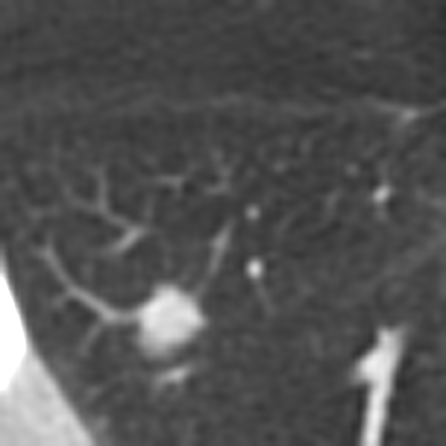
Thoracic CT, axial slice, magnified, lung window.
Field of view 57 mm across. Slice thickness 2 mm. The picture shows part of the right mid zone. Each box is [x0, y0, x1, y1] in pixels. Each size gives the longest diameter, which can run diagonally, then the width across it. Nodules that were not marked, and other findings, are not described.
Findings: There is a solid nodule in the right mid lung, measuring about 10 x 8 mm. It lies within [141, 293, 204, 363].